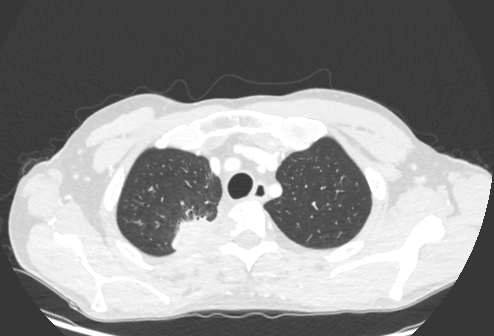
CT of the chest, an overview slice, then enlarged views.
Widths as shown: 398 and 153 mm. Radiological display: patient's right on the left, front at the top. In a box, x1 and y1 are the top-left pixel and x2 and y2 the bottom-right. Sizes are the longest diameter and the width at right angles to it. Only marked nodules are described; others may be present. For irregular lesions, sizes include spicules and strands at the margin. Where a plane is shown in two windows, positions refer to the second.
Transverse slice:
A lobulated or irregular solid mass is seen in the right upper lung, posteriorly; it measures about 82 x 38 mm on this slice. Position: x1=145 y1=200 x2=235 y2=276.
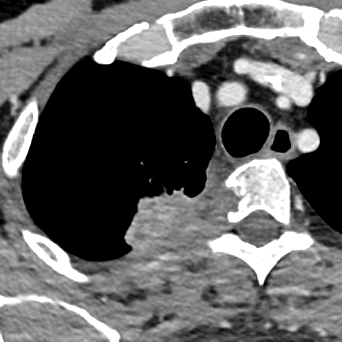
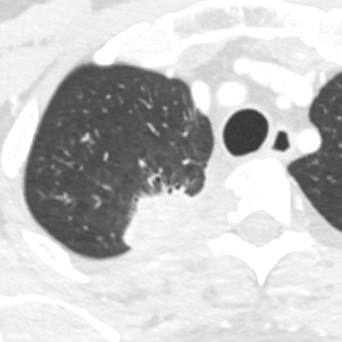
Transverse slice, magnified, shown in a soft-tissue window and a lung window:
It measures about 82 x 38 mm on this slice. On the soft-tissue window it remains visible, about 60 HU. It lies within x1=75 y1=158 x2=237 y2=294.
Impression: Solid mass in the upper zone of the right lung, up to 82 mm on these images.